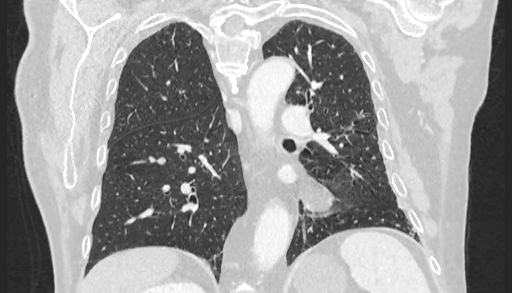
CT of the lungs, contrast-enhanced, coronal reformat, lung window.
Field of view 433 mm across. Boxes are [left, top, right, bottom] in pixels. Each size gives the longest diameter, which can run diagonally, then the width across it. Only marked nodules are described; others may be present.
- Findings: There is a solid nodule in the mid zone of the right lung, measuring about 6 mm.
- Position: [159, 158, 165, 163].